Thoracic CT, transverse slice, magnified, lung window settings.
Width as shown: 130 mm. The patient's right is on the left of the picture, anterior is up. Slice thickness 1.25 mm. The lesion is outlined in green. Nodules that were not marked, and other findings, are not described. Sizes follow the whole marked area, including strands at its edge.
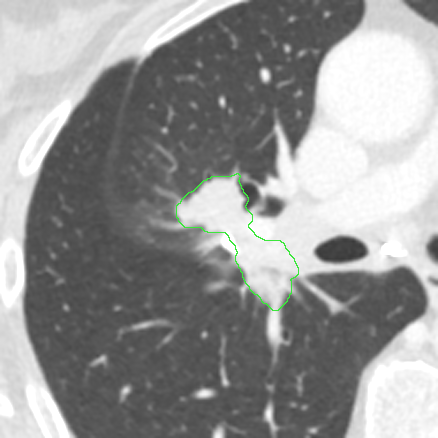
On this image: Irregular solid mass in the lung, abutting the mediastinal or hilar structures, about 43 x 23 mm.
Summary: 43 mm solid mass in the lung.